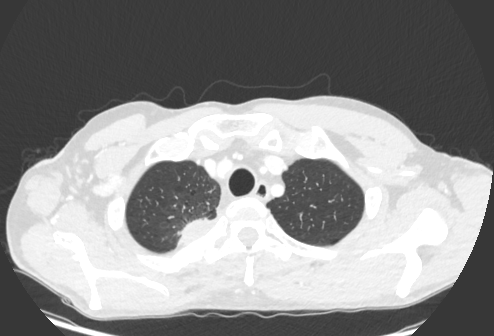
CT of the chest with intravenous contrast, four axial slices from top to bottom, lung window.
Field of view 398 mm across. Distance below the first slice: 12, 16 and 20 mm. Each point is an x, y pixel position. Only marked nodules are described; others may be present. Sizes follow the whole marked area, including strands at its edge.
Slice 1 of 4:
This slice shows a solid lung mass of about 3.6 x 1.4 cm in the right upper zone, posteriorly. It lies at (199, 228).
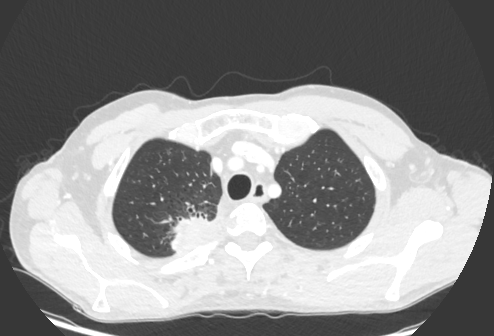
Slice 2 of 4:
It measures about 6.3 x 3.7 cm on this slice. Location on the image: (191, 233).
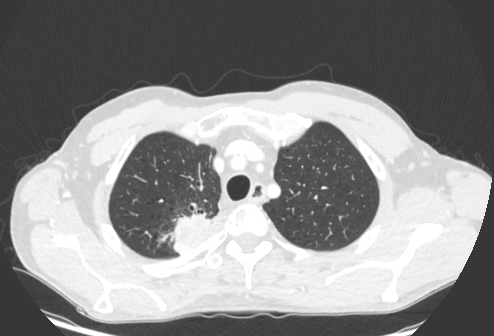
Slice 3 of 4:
The lung mass measures about 5.8 x 3.2 cm here. Location on the image: (191, 232).
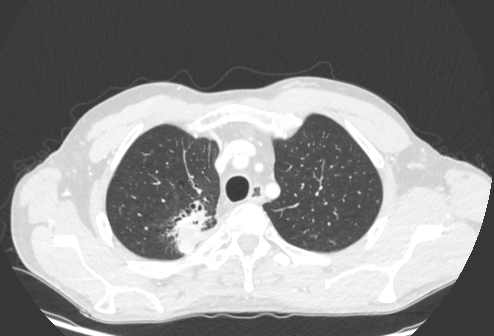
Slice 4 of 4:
It measures about 3.9 x 3.3 cm on this slice. Location on the image: (189, 228).
Conclusion: Solid lung mass in the right upper zone, up to 6.3 cm on these images.